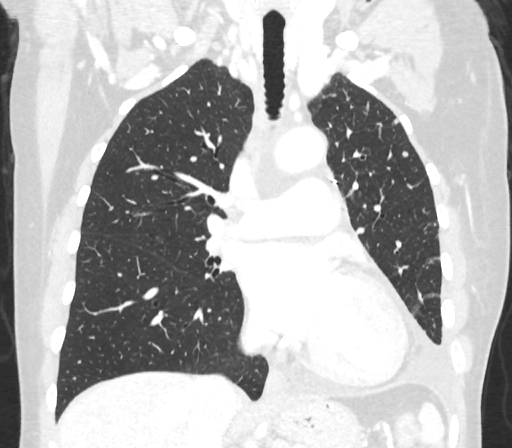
CT of the chest, coronal reformat, lung window settings.
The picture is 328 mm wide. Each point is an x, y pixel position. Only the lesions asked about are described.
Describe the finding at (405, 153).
Nodule in the left upper lobe, about 0.5 x 0.4 cm.
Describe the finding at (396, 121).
Nodule in the upper zone of the left lung, about 0.4 x 0.4 cm.